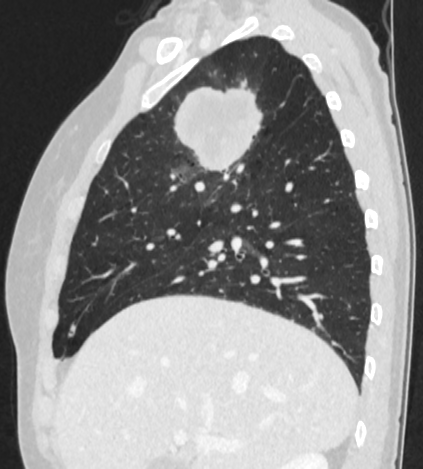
Thoracic CT, contrast-enhanced, sagittal reconstruction, lung window settings.
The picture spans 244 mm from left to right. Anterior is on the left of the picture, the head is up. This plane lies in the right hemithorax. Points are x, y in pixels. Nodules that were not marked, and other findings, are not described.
{"findings": "There is a solid mass in the upper zone of the right lung, measuring about 5.5 x 4.8 cm.", "position": "(220, 126).", "impression": "Right upper lung: solid mass, 5.5 cm."}